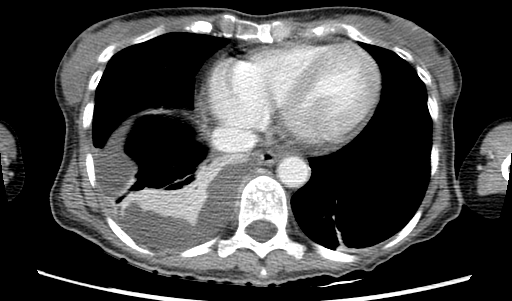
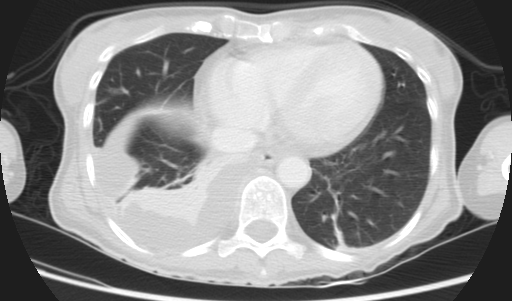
CT of the chest, transverse slice, mediastinal window, then lung window.
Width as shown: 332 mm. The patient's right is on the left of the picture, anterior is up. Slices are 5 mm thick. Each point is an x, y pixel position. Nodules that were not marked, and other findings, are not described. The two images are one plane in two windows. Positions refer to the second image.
On this image: There is a solid lesion in the right lung, posterior, measuring about 4.4 x 2.8 cm. It is of uniform soft-tissue density and hides the vessels within it. On the soft-tissue window it remains visible, about 20 HU. Location on the image: (116, 173).
Impression: 4.4 cm solid lesion in the right lung.